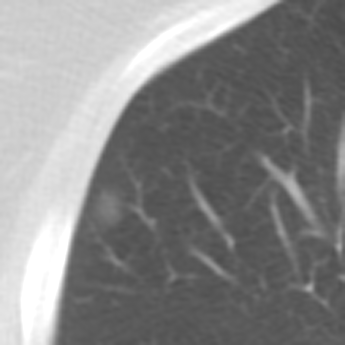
CT of the chest, three magnified axial slices from top to bottom, lung window (level -600, width 1600 HU).
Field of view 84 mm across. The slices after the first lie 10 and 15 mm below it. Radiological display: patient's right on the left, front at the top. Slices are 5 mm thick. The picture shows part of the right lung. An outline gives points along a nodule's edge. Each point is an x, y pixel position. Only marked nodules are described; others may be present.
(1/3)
Solid nodule in the right lung, about 0.8 x 0.6 cm. Its outline runs through 103,193 98,198 98,212 110,224 119,213 119,200 111,193.
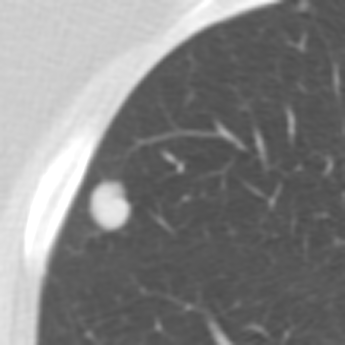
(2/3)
This slice shows a solid nodule of about 1.2 x 1.0 cm in the right lung. It is of uniform soft-tissue density and hides the vessels within it. Its edge follows 108,181 92,194 92,210 103,227 115,230 132,213 132,201 124,187.
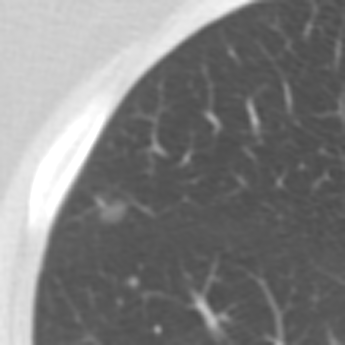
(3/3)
A solid nodule is seen in the right lung; it measures about 0.7 x 0.5 cm on this slice. Outline: 98,216 107,224 117,224 126,209 102,206.
Summary: Solid nodule in the right lung, up to 1.2 cm on these images.